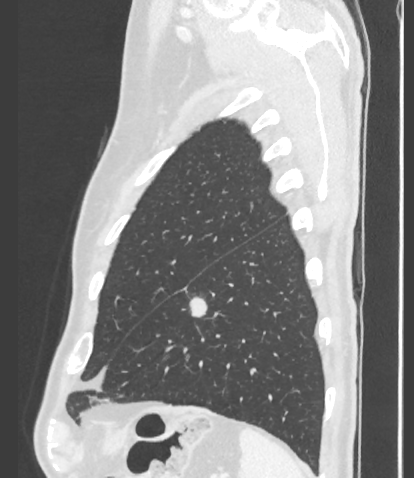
Thoracic CT, contrast-enhanced, sagittal reformat, lung window.
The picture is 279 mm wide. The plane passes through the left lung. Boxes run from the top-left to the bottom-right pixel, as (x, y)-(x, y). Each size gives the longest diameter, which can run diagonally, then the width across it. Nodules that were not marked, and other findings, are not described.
- Findings: A solid nodule is seen in the lower zone of the left lung; it measures about 16 x 15 mm on this plane.
- Appearance: It is of uniform soft-tissue density and hides the vessels within it.
- Position: It lies within (189, 297)-(208, 317).